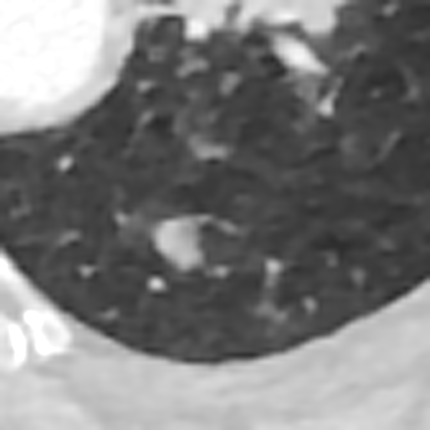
Chest CT, series of four magnified axial images, cranial to caudal, lung window settings.
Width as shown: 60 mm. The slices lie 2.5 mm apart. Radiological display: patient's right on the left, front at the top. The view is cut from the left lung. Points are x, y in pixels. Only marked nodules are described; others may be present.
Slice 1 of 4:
There is a solid nodule in the left lung, measuring about 7 mm. It lies at (180, 239).
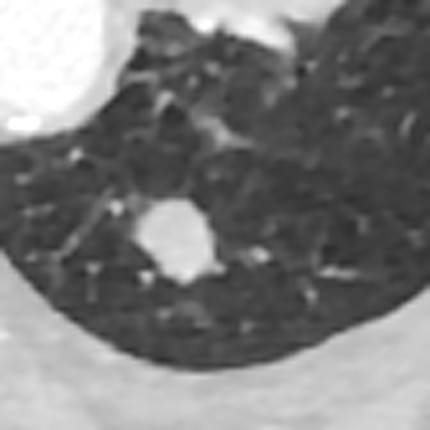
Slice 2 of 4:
About 12 x 11 mm here. It is dense throughout, with no ground-glass part.
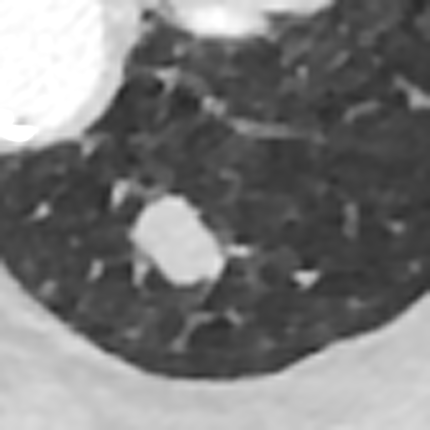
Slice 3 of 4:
It measures about 14 x 11 mm on this slice.
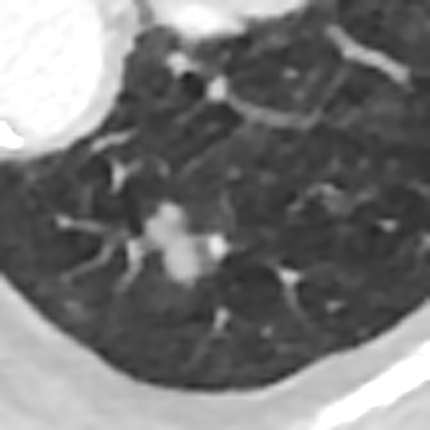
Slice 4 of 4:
The nodule measures about 11 x 6 mm here.
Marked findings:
Solid nodule in the left lung, up to 14 mm on these images.